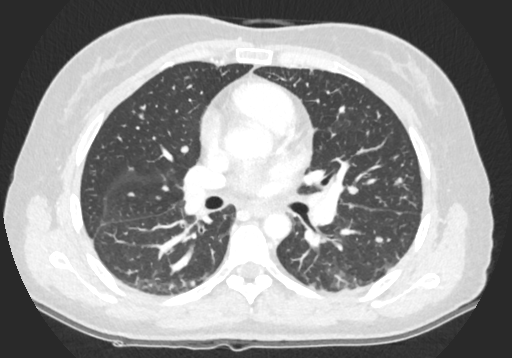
CT of the chest, axial slice, lung window.
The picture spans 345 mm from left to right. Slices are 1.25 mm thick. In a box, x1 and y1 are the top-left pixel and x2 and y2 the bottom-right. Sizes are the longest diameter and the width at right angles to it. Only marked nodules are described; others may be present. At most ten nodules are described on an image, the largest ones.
Findings: There are 12 pulmonary nodules on this slice. (1) 0.4 x 0.3 cm nodule in the right mid lung, away from the chest wall, within x1=128 y1=192 x2=134 y2=196. (2) Nodule, 0.5 x 0.5 cm, in the mid zone of the right lung, anterior, within x1=138 y1=112 x2=144 y2=119. (3) 0.4 x 0.4 cm nodule in the right mid zone, anteriorly, peripheral, within x1=139 y1=105 x2=145 y2=110. (4) 0.5 x 0.5 cm nodule in the right mid lung, within x1=162 y1=185 x2=168 y2=191. (5) 0.6 x 0.6 cm nodule in the right mid zone, within x1=181 y1=145 x2=189 y2=153. (6) Nodule, 0.5 x 0.5 cm, in the right mid zone, posterior, within x1=190 y1=280 x2=196 y2=287. (7) 0.6 x 0.5 cm nodule in the left mid zone, anteriorly, surrounded by aerated lung, within x1=339 y1=105 x2=346 y2=113. (8) 0.8 x 0.6 cm nodule in the mid zone of the left lung, within x1=348 y1=185 x2=357 y2=194. (9) Nodule, 0.6 x 0.5 cm, in the left mid zone, posteriorly, away from the chest wall, within x1=376 y1=237 x2=383 y2=243. (10) Nodule, 0.6 x 0.4 cm, in the left mid zone, within x1=395 y1=177 x2=403 y2=185.
IMPRESSION: Multiple pulmonary nodules in both lungs, up to 0.8 cm here.